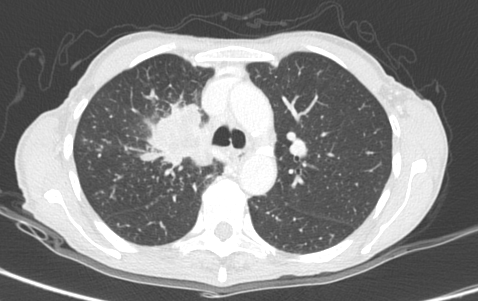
Thoracic CT with intravenous contrast, axial image, lung window settings.
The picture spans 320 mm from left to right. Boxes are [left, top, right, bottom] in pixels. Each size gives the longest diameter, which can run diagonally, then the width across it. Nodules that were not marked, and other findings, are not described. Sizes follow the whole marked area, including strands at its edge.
On this image: A solid lung mass is seen in the right upper lung; it measures about 51 by 46 mm on this slice. It is larger on the slices above. It lies within [141, 104, 212, 165].